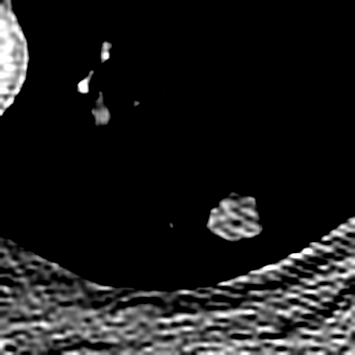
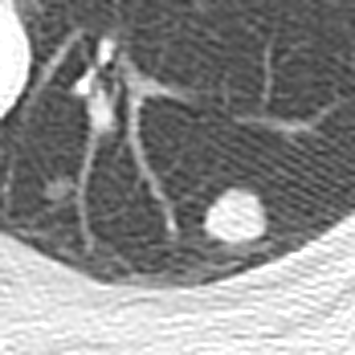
Thoracic CT, targeted transverse slice, mediastinal window, then lung window.
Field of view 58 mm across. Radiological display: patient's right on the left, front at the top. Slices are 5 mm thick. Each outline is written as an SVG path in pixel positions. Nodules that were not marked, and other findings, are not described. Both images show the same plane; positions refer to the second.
Findings: Two nodules are seen on this slice. (1) 5 by 3 mm nodule, outline M45 190L52 199L75 193L71 180H59Z. (2) Solid nodule, 11 by 10 mm, close to the pleura, outline M242 188L198 224L223 244L249 248L260 242L264 218Z.
IMPRESSION: Multiple pulmonary nodules, up to 11 mm here.